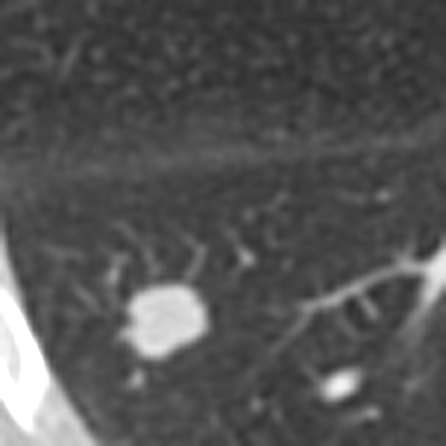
Chest CT, transverse slice, magnified, lung window.
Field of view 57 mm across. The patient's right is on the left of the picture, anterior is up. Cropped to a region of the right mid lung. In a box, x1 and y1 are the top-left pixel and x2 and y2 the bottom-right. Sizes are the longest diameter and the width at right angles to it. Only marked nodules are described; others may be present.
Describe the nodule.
Solid lung nodule in the right mid lung, peripheral, about 12 by 10 mm.
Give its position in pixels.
Position: x1=124 y1=288 x2=210 y2=357.